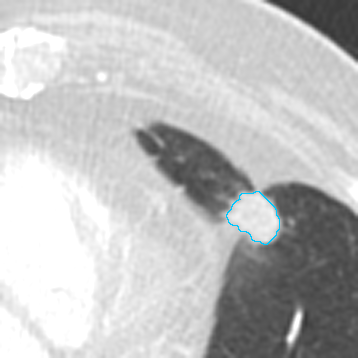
CT of the chest, magnified axial slice, lung window (level -600, width 1600 HU).
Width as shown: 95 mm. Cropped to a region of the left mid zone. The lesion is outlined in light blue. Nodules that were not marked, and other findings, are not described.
On this image: A solid pulmonary nodule is seen in the mid zone of the left lung; it measures about 14 by 12 mm on this slice. It is of uniform soft-tissue density and hides the vessels within it.